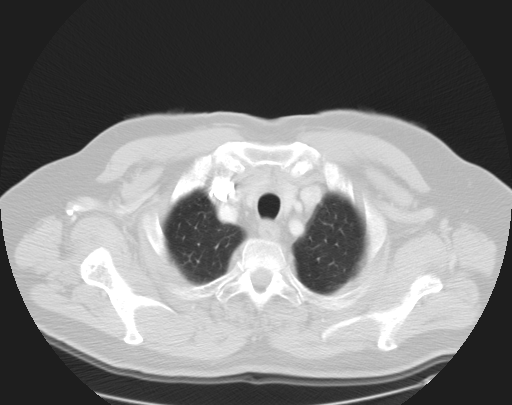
CT of the lungs with intravenous contrast, four axial slices from top to bottom, lung window.
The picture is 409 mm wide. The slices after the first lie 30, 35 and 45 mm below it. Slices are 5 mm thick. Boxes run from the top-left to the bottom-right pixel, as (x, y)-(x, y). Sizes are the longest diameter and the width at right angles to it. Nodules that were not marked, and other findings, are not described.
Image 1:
No marked nodule on this slice.
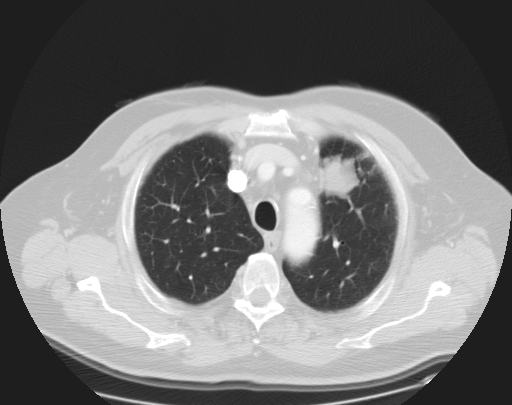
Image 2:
Solid mass in the left lung, anterior, about 36 by 35 mm. It lies within (322, 155)-(358, 194).
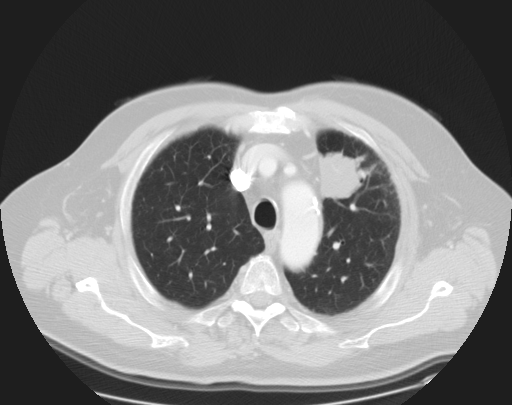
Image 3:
At this level it is about 49 by 46 mm. It lies within (318, 152)-(373, 200).
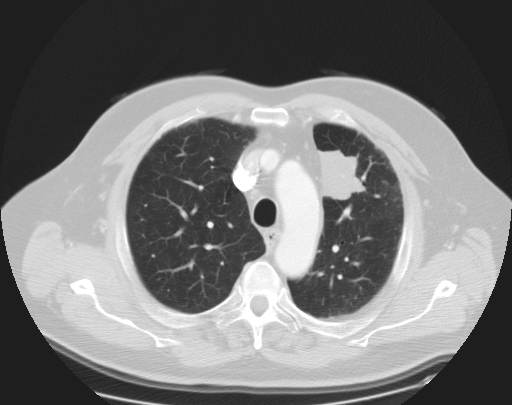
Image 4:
About 49 by 40 mm here. It is of uniform soft-tissue density and hides the vessels within it. Location on the image: (318, 152)-(365, 199).
Summary: Solid mass in the left lung, up to 49 mm on these images.